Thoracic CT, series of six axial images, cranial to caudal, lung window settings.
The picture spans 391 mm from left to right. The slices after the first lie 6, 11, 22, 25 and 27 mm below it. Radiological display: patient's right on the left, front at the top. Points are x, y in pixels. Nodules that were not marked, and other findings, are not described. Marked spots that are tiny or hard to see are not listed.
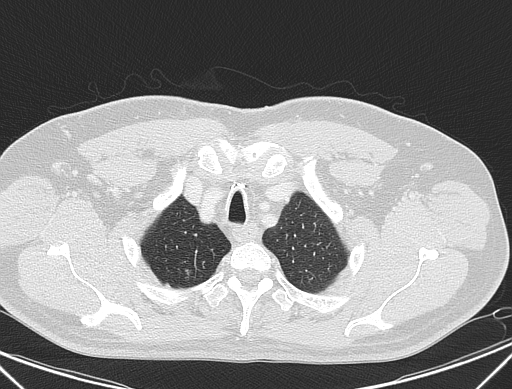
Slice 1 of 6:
A nodule is seen in the right upper lobe, posterior; it measures about 6 mm on this slice. It lies at (188, 272).
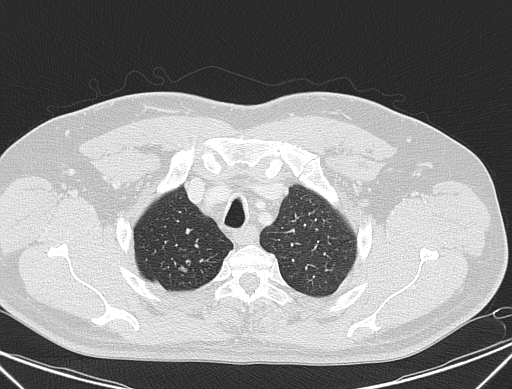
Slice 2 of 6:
Nodule in the right upper lobe, posteriorly, close to the pleura, about 8 by 5 mm. It lies at (181, 268).
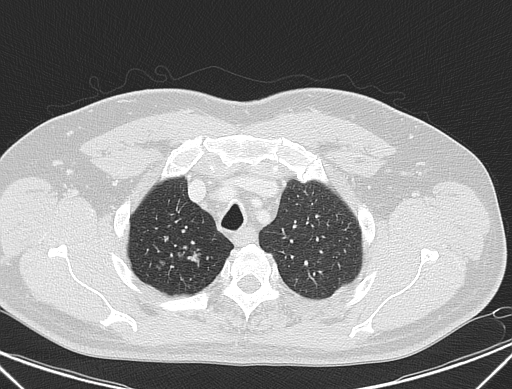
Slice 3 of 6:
There are four pulmonary nodules on this slice. (1) Nodule, 5 by 3 mm, in the right upper zone, posterior, surrounded by aerated lung, at (163, 263). (2) Nodule, 5 mm, in the right upper lung, surrounded by aerated lung, at (167, 238). (3) 5 mm subsolid lesion in the right upper lobe, at (180, 255). (4) 11 by 7 mm subsolid lesion in the right upper lobe, at (196, 257).
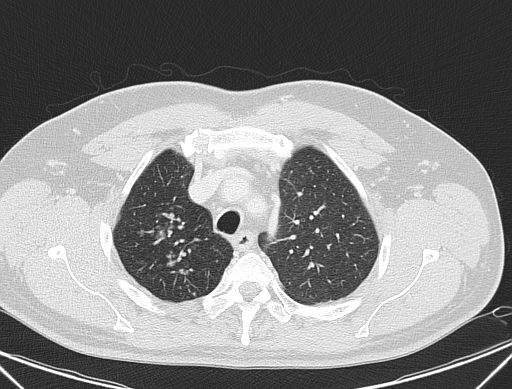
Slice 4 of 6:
At least two nodules are seen on this slice. (1) 12 by 9 mm irregular nodule or cluster of touching nodules in the right upper zone, posteriorly, surrounded by aerated lung, at (171, 263). (2) 8 by 5 mm nodule in the right upper lung, posterior, at (181, 271).
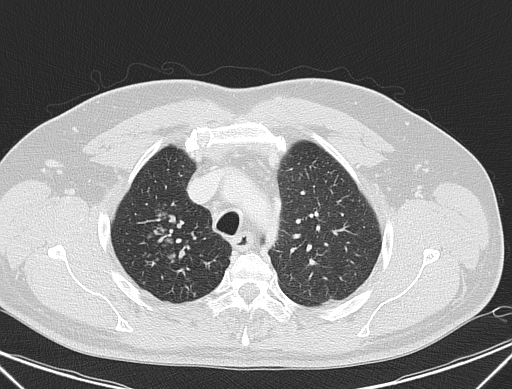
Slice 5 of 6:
This slice shows at least three nodules. (1) Nodule, 4 by 2 mm, in the upper zone of the right lung, away from the chest wall, at (149, 236). (2) 7 by 5 mm irregular nodule or cluster of touching nodules in the right upper zone, away from the chest wall, at (164, 215). (3) Part-solid nodule, 8 by 5 mm, in the upper zone of the right lung, posteriorly, at (173, 256).
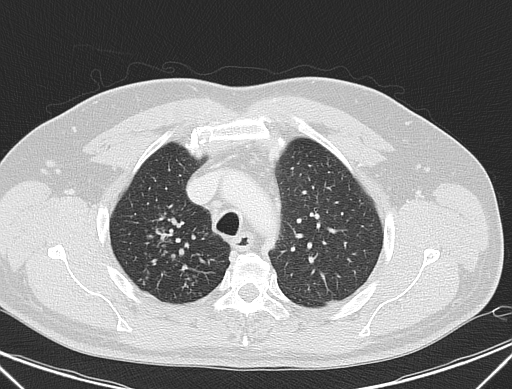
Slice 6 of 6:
This slice shows at least two nodules. (1) 6 by 4 mm nodule in the right upper lung, surrounded by aerated lung, at (165, 251). (2) 5 mm part-solid nodule in the right upper zone, posteriorly, at (173, 256).
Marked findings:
These slices show multiple nodules in the right lung.